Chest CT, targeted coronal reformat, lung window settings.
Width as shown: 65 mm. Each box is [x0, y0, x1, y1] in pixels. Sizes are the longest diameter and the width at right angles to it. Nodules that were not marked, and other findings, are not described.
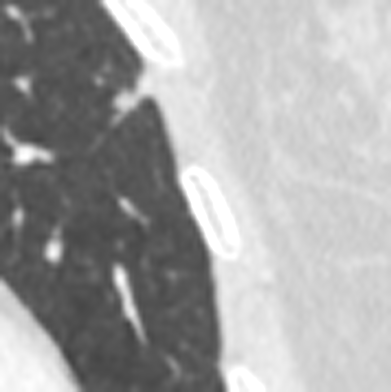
Findings: There is a solid nodule in the lung, measuring about 6 x 4 mm. Position: [113, 90, 144, 114].